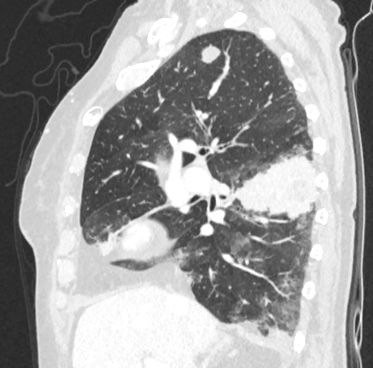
Thoracic CT, contrast-enhanced, sagittal reformatted image, lung window (level -550, width 1400 HU).
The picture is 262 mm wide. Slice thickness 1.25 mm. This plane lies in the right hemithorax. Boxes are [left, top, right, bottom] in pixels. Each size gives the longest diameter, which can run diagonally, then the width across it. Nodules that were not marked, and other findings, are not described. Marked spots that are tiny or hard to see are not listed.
- Findings: There is a solid nodule in the right upper lobe, measuring about 1.4 x 1.1 cm.
- Appearance: It is dense throughout, with no ground-glass part.
- Position: Its bounding box is [202, 47, 219, 62].
- Impression: Right upper lobe: solid nodule, 1.4 cm.